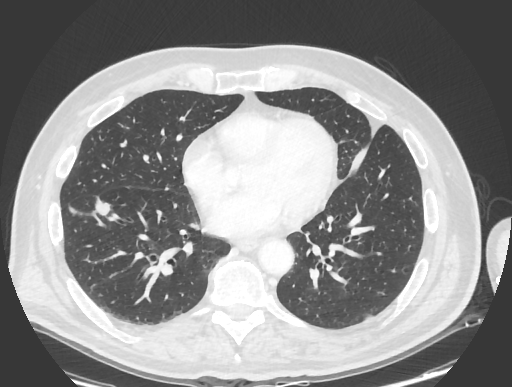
Chest CT, transverse slice, lung window settings.
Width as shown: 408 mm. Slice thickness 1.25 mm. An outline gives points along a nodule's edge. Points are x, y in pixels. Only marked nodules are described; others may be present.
This slice shows at least three lesions. (1) 14 x 6 mm irregular nodule or cluster of touching nodules in the right lung, outline (68, 206) (68, 208) (72, 214) (74, 215) (76, 214) (82, 215) (83, 214) (82, 212) (78, 210) (77, 211). (2) 17 x 14 mm nodule in the right lung, outline (97, 196) (96, 203) (93, 207) (94, 210) (102, 215) (108, 214) (110, 211) (111, 205) (102, 201). (3) Elongated opacity, 30 x 8 mm, in the left lung, outline (368, 145) (360, 150) (355, 156) (349, 177) (356, 174) (359, 166) (368, 150).